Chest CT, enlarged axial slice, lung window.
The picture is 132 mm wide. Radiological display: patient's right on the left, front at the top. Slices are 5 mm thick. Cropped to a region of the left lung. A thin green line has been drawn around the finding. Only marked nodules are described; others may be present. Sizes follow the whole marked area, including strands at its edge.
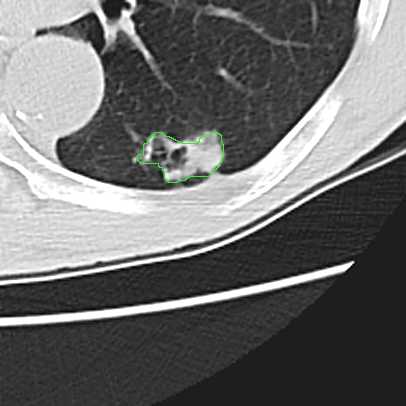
Findings: A lung mass is seen in the left lung; it measures about 28 by 16 mm on this slice.